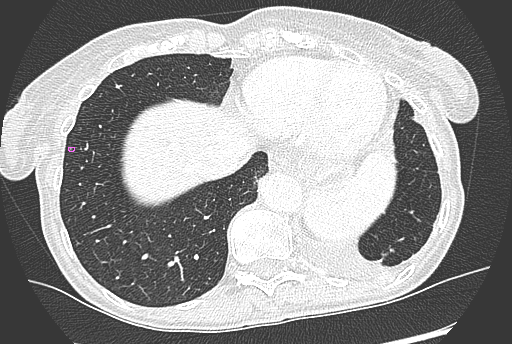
Chest CT, contrast-enhanced, transverse slice, lung window.
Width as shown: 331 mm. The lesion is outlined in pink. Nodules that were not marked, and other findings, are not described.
Description: This slice shows a nodule of about 3 mm in the right lower lung, close to the pleura.